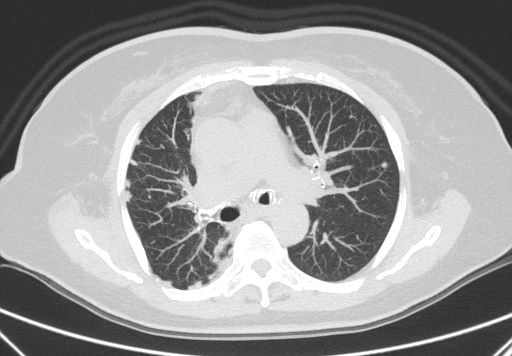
CT of the chest, 8 mm axial MIP, lung window.
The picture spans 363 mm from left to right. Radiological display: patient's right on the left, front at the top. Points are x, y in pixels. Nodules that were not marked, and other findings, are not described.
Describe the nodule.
There is a pulmonary nodule in the left lung, measuring about 5 mm.
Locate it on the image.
Location on the image: (384, 165).